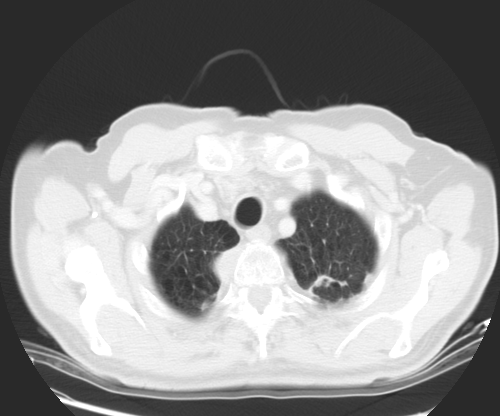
Chest CT with intravenous contrast, series of six axial images, cranial to caudal, lung window (level -550, width 1400 HU).
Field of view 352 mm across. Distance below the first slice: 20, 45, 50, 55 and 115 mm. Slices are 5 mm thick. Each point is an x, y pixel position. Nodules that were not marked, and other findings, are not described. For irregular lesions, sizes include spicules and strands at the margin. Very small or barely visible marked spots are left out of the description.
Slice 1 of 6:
Four lesions are seen on this slice. (1) 6 mm nodule in the right apical lung, posteriorly, abutting the mediastinal or hilar structures, at (205, 306). (2) 44 by 15 mm solid lung mass in the right upper lung, at (224, 266). (3) Nodule, 6 mm, in the left apical lung, posterior, peripheral, at (319, 283). (4) Nodule, 9 by 4 mm, in the left apical lung, posteriorly, abutting the pleura, at (368, 280).
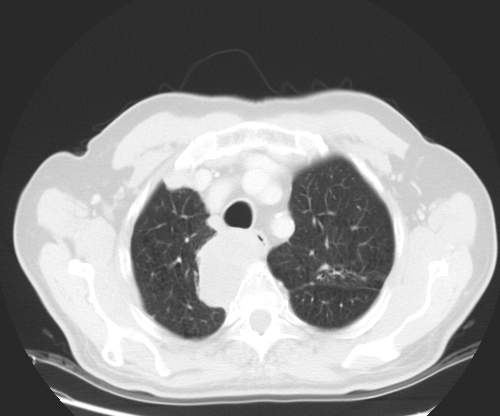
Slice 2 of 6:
This slice shows at least two lesions. (1) 33 by 23 mm group of merging nodules or irregular mass in the right upper lung, anteriorly, at (178, 180). (2) Solid lung mass, 74 by 49 mm, in the right upper zone, against the mediastinum or hilum, at (223, 264).
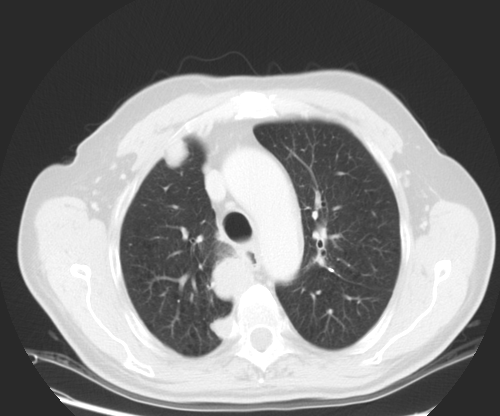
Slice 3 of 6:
At least two lesions are seen on this slice. (1) 22 by 16 mm solid lesion in the right upper lung, anterior, at (175, 157). (2) 59 by 27 mm irregular mass or group of merging nodules in the right upper zone, at (229, 279).
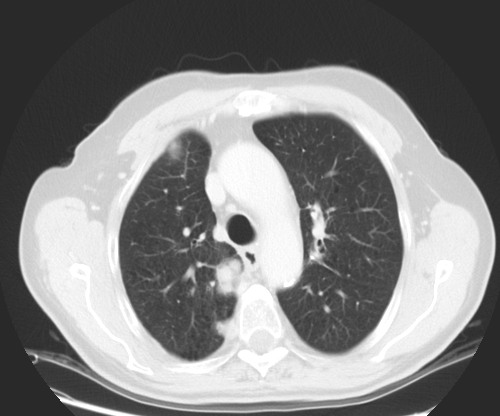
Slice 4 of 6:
This slice shows two pulmonary nodules. (1) Solid lesion, 14 by 12 mm, in the right upper lung, anteriorly, at (175, 150). (2) Solid nodule, 29 by 18 mm, in the upper zone of the right lung, at (228, 271).
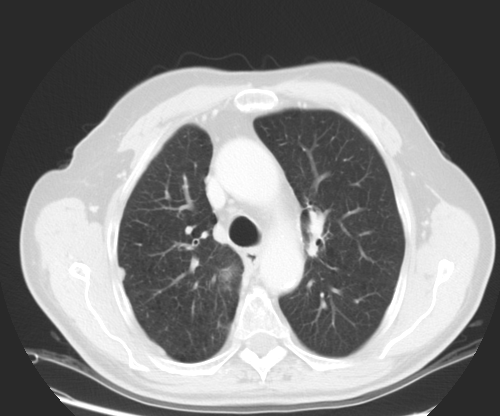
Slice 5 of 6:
A nodule is seen in the upper zone of the right lung, in contact with the chest wall pleura; it measures about 10 by 5 mm on this slice. Location on the image: (123, 273).
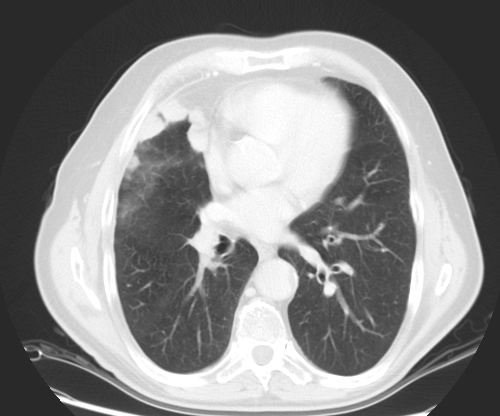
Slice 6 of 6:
A group of merging nodules or irregular mass is seen in the right lung, anteriorly; it measures about 74 by 43 mm on this slice. Position: (198, 136).
Impression: These slices show multiple lesions in both lungs.